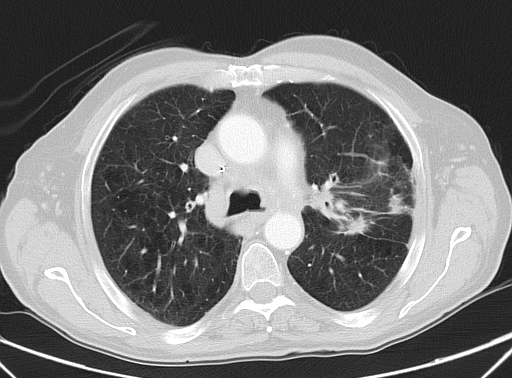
CT of the chest with intravenous contrast, axial image, lung window settings.
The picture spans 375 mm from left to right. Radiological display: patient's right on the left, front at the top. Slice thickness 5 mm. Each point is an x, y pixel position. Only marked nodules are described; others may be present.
{"findings": "This slice shows two pulmonary nodules. (1) 16 by 11 mm solid lung nodule in the left upper lobe, at (357, 227). (2) 15 by 12 mm solid lung nodule in the left upper lobe, at (395, 204).", "impression": "Multiple pulmonary nodules in the left lung, up to 16 mm here."}